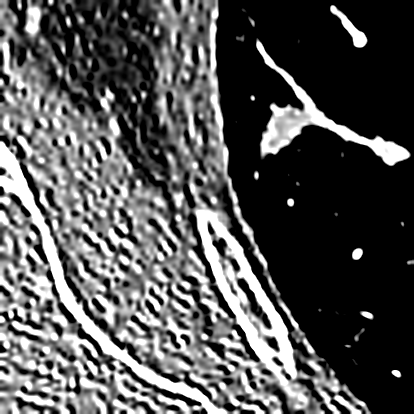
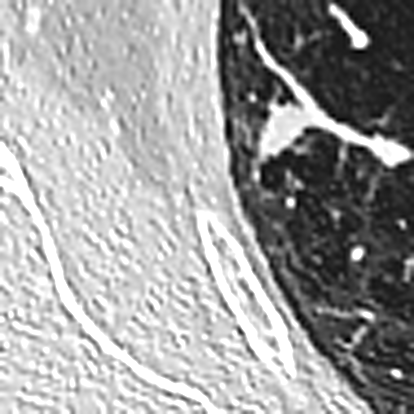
Thoracic CT, enlarged axial image, mediastinal window, then lung window.
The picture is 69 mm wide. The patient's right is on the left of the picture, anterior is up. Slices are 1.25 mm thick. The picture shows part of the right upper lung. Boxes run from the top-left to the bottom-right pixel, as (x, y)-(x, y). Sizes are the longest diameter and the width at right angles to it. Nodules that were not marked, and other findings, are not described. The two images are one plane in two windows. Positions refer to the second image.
On this image: Solid nodule in the right upper zone, peripheral, about 10 by 6 mm. It is of uniform soft-tissue density and hides the vessels within it. Its bounding box is (260, 106)-(307, 162).
Impression: Solid nodule in the right upper zone, 10 mm.